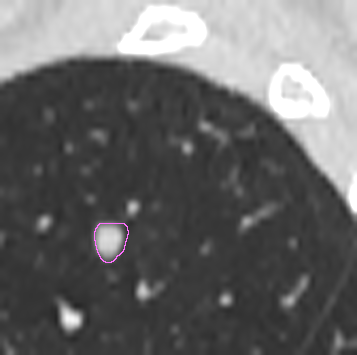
Thoracic CT, enlarged sagittal reformat, lung window.
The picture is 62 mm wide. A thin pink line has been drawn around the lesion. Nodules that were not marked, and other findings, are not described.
Description: Solid nodule in the lung, about 7 mm.
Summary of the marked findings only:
Solid nodule in the lung, 6 mm in average diameter.